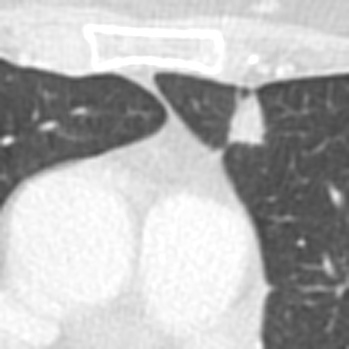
CT of the lungs, enlarged transverse slice, lung window (level -600, width 1600 HU).
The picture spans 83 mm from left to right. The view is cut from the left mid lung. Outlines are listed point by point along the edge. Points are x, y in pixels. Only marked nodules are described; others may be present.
On this image: Solid nodule in the mid zone of the left lung, about 1.4 x 1.0 cm. It is dense throughout, with no ground-glass part. Its edge follows 254,92 235,106 229,118 228,138 233,148 265,147 266,125 259,96.
Summary: 1.4 cm solid nodule in the left mid lung.